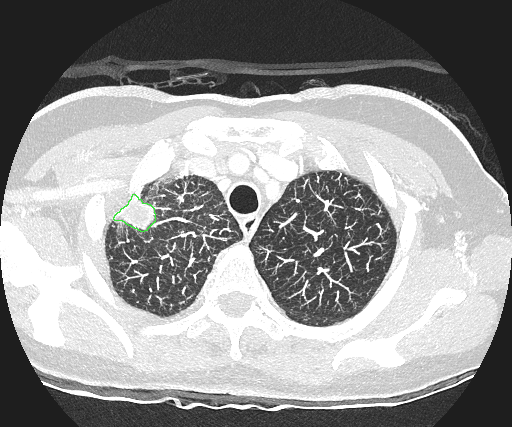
CT of the lungs, contrast-enhanced, 9 mm axial MIP, lung window (level -450, width 1500 HU).
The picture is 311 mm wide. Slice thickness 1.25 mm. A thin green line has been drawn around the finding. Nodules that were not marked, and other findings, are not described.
This projection shows a solid nodule of about 25 x 22 mm in the right upper lung.